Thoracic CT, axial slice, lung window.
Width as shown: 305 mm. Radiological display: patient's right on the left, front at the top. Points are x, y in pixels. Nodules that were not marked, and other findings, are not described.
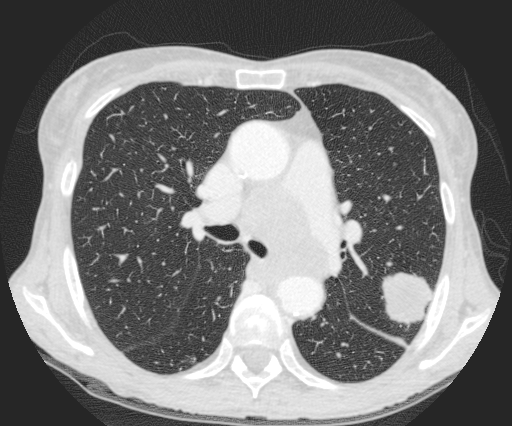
{"findings": "This slice shows a solid mass of about 34 x 32 mm in the left mid zone. It is larger on the slices below.", "position": "(406, 297)."}